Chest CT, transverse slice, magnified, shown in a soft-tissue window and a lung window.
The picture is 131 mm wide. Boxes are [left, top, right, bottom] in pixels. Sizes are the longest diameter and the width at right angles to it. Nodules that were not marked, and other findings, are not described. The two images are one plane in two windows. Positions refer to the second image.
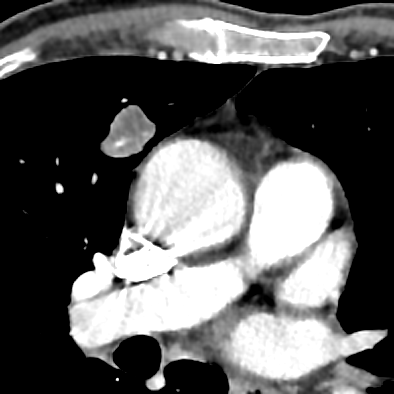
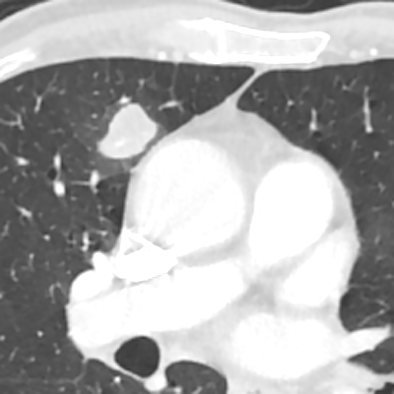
Solid nodule in the lung, against the mediastinum or hilum, about 21 by 16 mm. It is of soft-tissue attenuation, about 50 HU. Its bounding box is [99, 102, 157, 161].